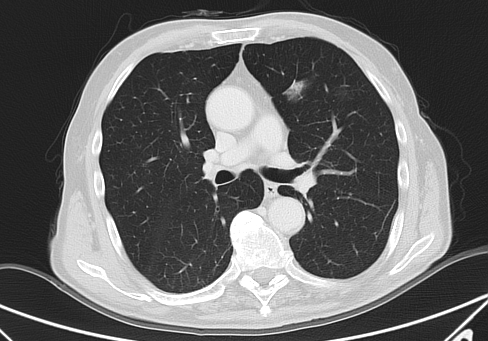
CT of the chest with intravenous contrast, axial image through the mid lungs, lung window (level -450, width 1500 HU).
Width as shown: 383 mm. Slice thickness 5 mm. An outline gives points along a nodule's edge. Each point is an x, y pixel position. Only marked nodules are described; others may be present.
Findings: This slice shows a lung nodule of about 17 by 8 mm in the mid zone of the left lung, anterior. Outline: 301,81 296,81 294,87 287,93 289,99 291,99 296,94 299,93 302,86.